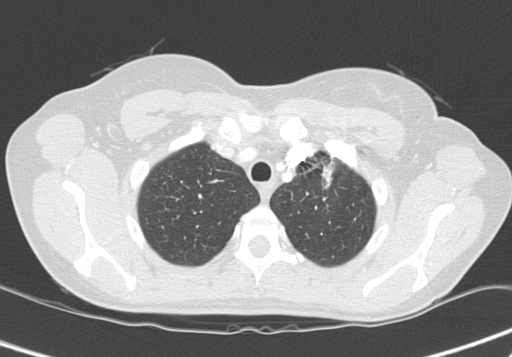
Thoracic CT with intravenous contrast, axial slice at the level of the upper lung zones, lung window settings.
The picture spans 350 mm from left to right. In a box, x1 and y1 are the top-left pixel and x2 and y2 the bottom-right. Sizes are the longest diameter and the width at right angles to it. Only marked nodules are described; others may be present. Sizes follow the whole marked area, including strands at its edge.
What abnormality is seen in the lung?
A nodule is seen in the left upper lobe, anteriorly; it measures about 20 x 9 mm on this slice.
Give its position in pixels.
Position: x1=322 y1=162 x2=335 y2=190.